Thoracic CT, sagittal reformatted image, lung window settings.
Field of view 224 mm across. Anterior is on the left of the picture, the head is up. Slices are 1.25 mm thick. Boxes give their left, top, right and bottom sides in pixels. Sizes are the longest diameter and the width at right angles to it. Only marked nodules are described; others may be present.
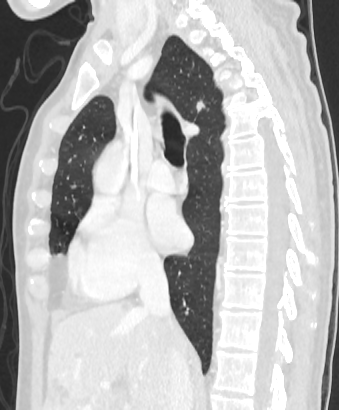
This plane shows a solid nodule of about 8 x 6 mm in the upper lobe. It is of uniform soft-tissue density and hides the vessels within it. Position: left=197, top=100, right=205, bottom=110.